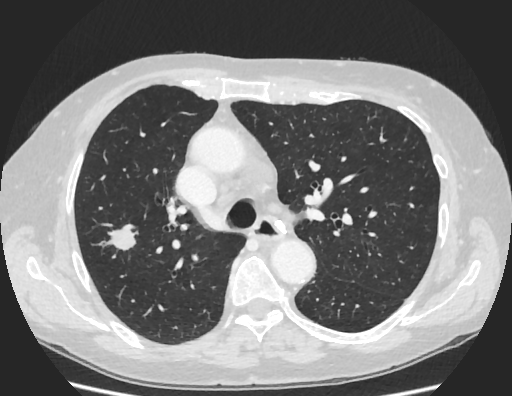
Thoracic CT, axial slice, lung window.
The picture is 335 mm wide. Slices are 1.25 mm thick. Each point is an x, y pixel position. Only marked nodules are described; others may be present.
FINDINGS: Solid nodule in the right lung, surrounded by aerated lung, about 21 by 15 mm. Location on the image: (123, 239).
IMPRESSION: Solid nodule in the right lung, 21 mm.